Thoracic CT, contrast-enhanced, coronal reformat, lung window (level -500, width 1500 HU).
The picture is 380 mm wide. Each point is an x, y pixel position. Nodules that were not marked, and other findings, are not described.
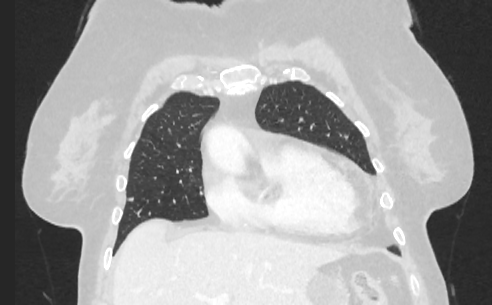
There is a nodule in the right lower lung, measuring about 5 mm. It lies at (131, 198).